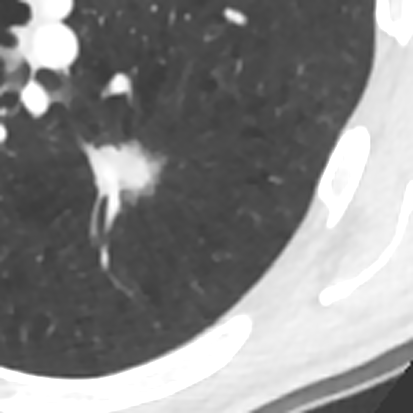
CT of the chest, five enlarged axial slices from top to bottom, lung window (level -600, width 1500 HU).
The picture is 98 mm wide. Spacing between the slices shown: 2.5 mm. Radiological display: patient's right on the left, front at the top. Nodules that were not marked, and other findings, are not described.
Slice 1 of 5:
A solid nodule is seen in the lung; it measures about 1.7 x 1.3 cm on this slice.
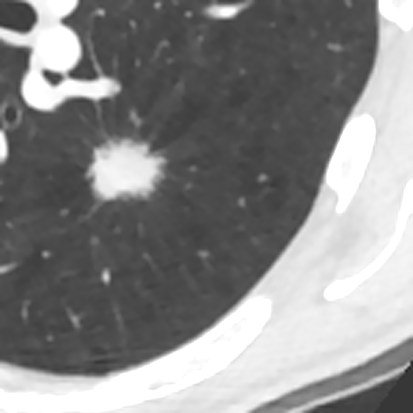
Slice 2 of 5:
About 2.0 x 1.7 cm here.
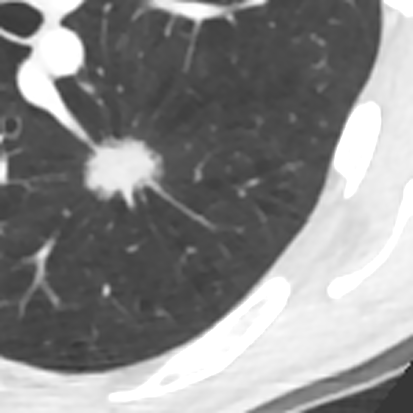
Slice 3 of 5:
The nodule measures about 2.0 x 1.8 cm here.
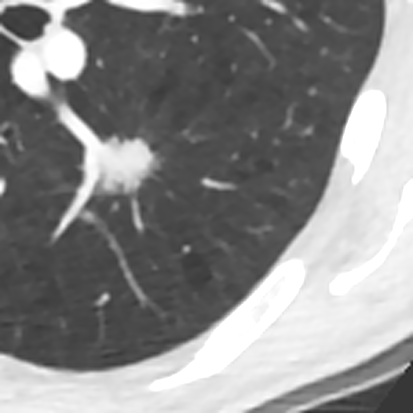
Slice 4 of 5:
At this level it is about 1.8 x 1.5 cm.
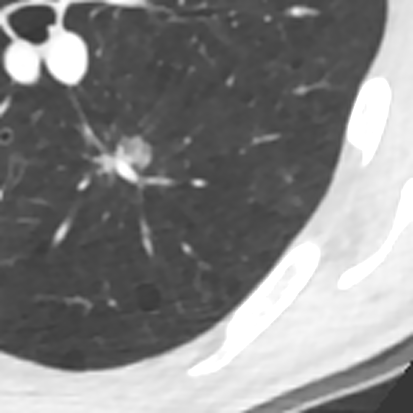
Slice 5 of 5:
At this level it is about 1.4 x 0.9 cm. It is larger on the slices above.
Impression: Solid nodule in the lung. It has a volume of about 2.3 mL and a craniocaudal extent of 14 mm.